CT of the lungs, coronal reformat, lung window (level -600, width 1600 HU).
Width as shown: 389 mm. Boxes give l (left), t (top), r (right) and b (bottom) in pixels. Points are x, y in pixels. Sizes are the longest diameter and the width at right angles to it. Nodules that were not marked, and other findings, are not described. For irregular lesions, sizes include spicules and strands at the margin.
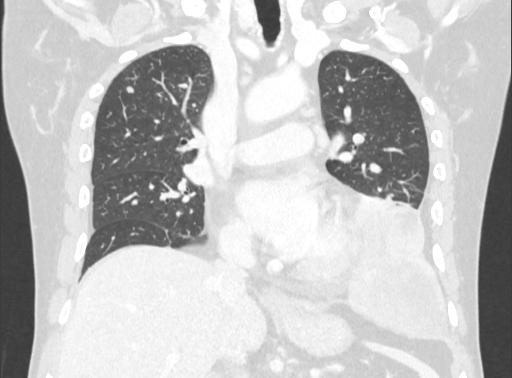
This plane shows two pulmonary lesions. (1) 5 mm pulmonary nodule in the right upper lung, at (131, 91). (2) Solid lung mass, 125 by 91 mm, in the left lung, within l=332, t=195, r=446, b=337.